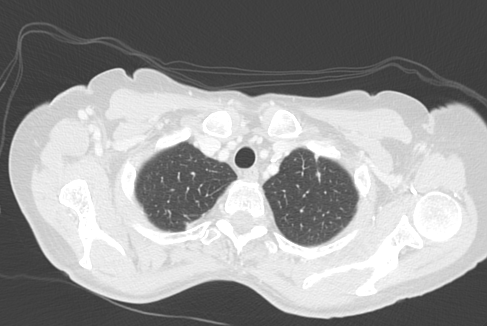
Thoracic CT, contrast-enhanced, six axial slices from top to bottom, lung window (level -600, width 1600 HU).
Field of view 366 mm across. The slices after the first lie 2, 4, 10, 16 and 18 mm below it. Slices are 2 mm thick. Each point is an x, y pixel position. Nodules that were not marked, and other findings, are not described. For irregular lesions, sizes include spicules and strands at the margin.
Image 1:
This slice shows at least two nodules. (1) 18 by 5 mm elongated opacity in the right upper zone, posteriorly, at (188, 225). (2) 4 mm nodule in the left upper lung, anteriorly, at (318, 174).
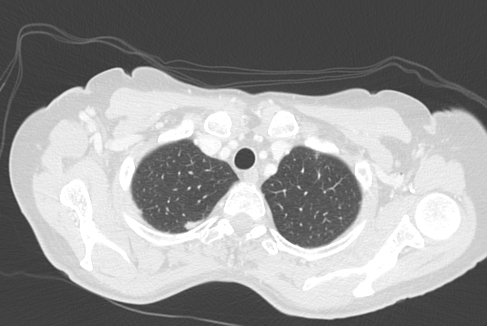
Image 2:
There is a nodule in the right upper lung, posterior, measuring about 16 by 7 mm. It lies at (190, 225).
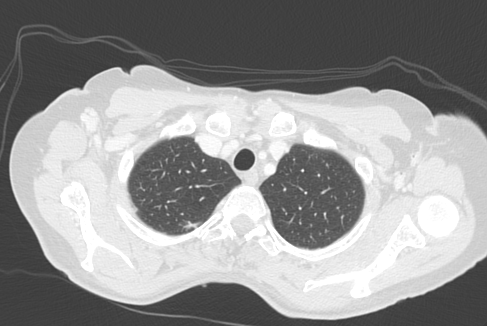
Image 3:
There is a nodule in the right upper zone, posterior, measuring about 13 by 6 mm. It lies at (190, 225).
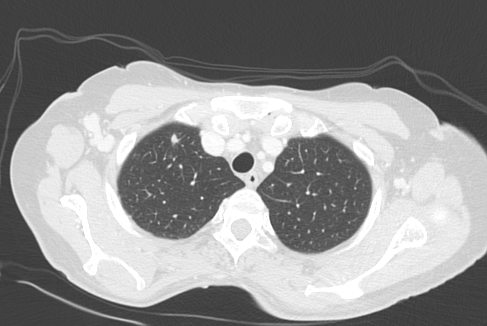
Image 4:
A nodule is seen in the right upper lung, anteriorly, close to the pleura; it measures about 9 by 7 mm on this slice. It lies at (174, 139).
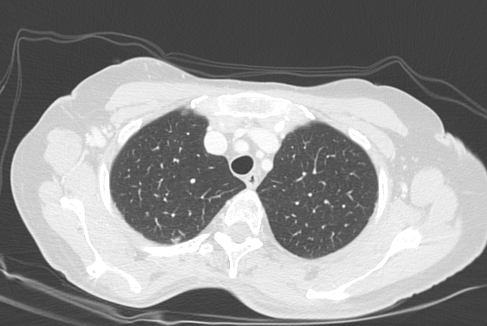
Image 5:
A nodule is seen in the upper zone of the right lung, posteriorly; it measures about 9 by 4 mm on this slice. It lies at (177, 240).
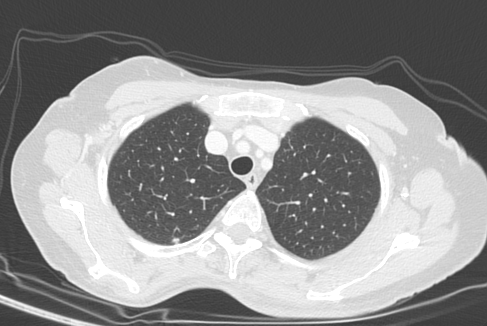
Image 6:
Nodule in the right upper lung, posteriorly, about 6 by 4 mm. Position: (177, 240).
Summary: These slices show multiple nodules in both lungs.